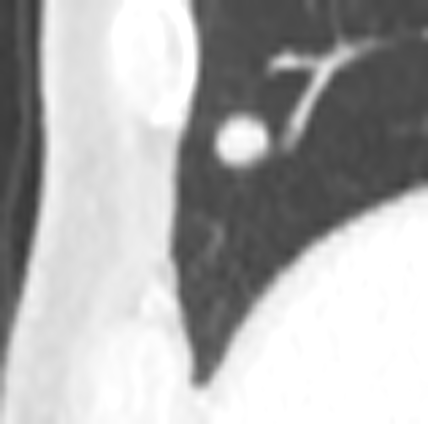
Chest CT, targeted sagittal reconstruction, lung window.
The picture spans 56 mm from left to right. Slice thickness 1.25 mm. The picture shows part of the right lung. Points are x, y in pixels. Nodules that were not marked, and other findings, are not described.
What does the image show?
There is a solid nodule in the right lung, measuring about 8 x 6 mm.
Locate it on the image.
It lies at (246, 139).